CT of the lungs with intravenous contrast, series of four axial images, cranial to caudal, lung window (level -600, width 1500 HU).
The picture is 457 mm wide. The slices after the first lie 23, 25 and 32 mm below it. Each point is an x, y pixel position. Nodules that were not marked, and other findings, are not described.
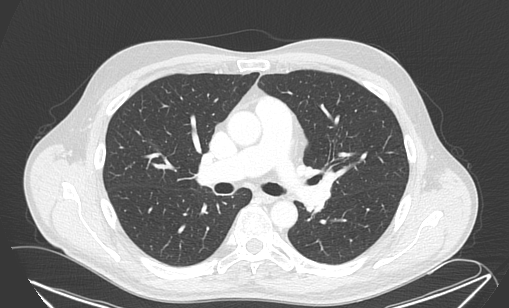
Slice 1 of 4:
No nodule is recorded at this level.
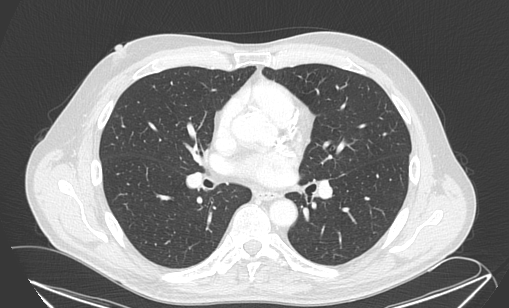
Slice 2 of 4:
A nodule is seen in the right mid lung, anteriorly; it measures about 3 mm on this slice. This slice passes near its upper edge. Location on the image: (117, 116).
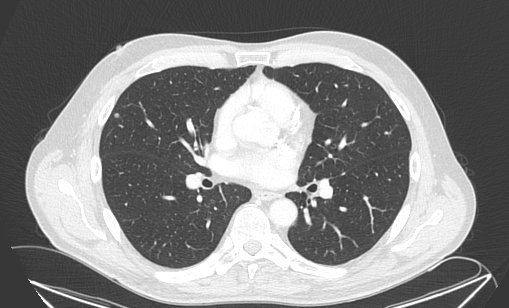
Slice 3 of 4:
This slice shows a nodule of about 6 mm in the mid zone of the right lung, anteriorly, peripheral. Position: (117, 115).
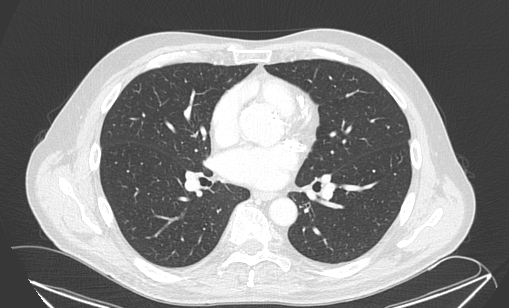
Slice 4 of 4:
No marked nodule on this slice.
IMPRESSION: Nodule in the mid zone of the right lung. It is 6 mm at its widest and spans 4 mm craniocaudally.